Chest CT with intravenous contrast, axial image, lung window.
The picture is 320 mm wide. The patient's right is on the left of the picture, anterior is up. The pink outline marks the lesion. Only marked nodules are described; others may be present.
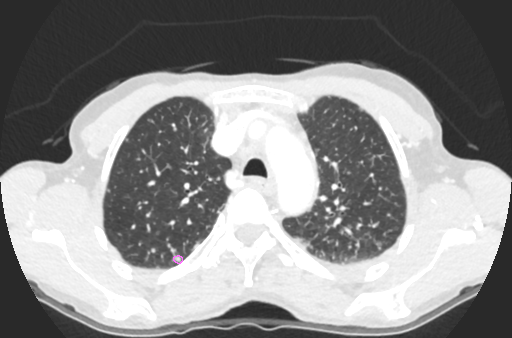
- Findings: This slice shows a pulmonary nodule of about 0.5 x 0.4 cm in the right upper lung, posterior.
- Impression: Pulmonary nodule in the upper zone of the right lung, mean diameter 0.4 cm.